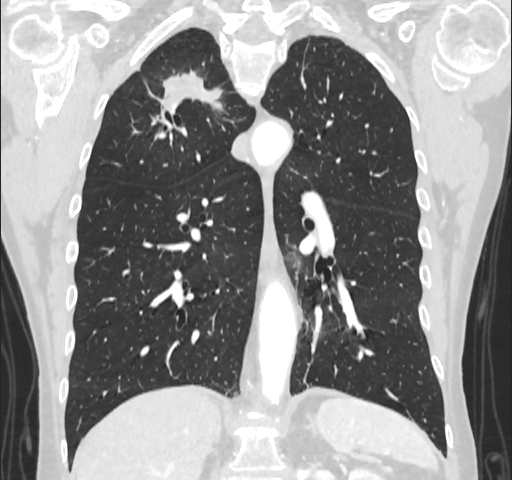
CT of the chest, coronal reformat, lung window.
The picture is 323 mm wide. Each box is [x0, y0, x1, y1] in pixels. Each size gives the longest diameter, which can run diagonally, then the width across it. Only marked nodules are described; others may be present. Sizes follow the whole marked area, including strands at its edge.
Description: There is a solid mass in the right upper lobe, measuring about 39 x 28 mm. Its bounding box is [161, 70, 220, 110].
Summary: Right upper lobe: solid mass, 39 mm.